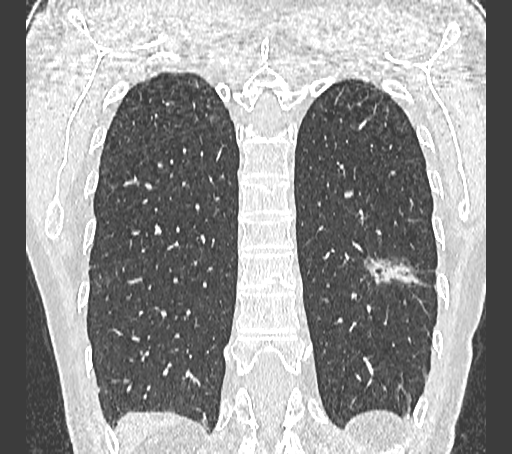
Chest CT without contrast, coronal reformat, lung window settings.
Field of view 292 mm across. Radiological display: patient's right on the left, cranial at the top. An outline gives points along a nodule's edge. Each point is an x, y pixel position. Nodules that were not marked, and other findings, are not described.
- Findings: This plane shows a mass of about 32 by 15 mm in the left lung.
- Appearance: It has both a ground-glass part and a denser solid part.
- Position: Its outline runs through (366, 265) (367, 271) (374, 275) (378, 282) (402, 282) (403, 284) (419, 283) (418, 278) (414, 274) (409, 273) (409, 268) (404, 263) (393, 263) (392, 261) (372, 261) (370, 264).